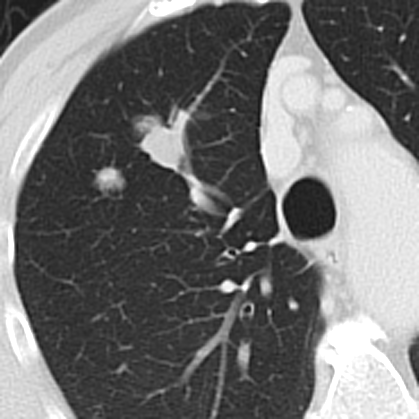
CT of the lungs, axial slice, magnified, lung window (level -450, width 1500 HU).
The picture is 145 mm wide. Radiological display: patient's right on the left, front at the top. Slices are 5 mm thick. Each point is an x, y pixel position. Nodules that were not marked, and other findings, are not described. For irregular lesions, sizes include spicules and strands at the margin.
At least two nodules are seen on this slice. (1) Nodule, 11 by 9 mm, surrounded by aerated lung, at (107, 181). (2) 22 by 18 mm cluster of touching nodules or irregular nodule, away from the chest wall, at (165, 144).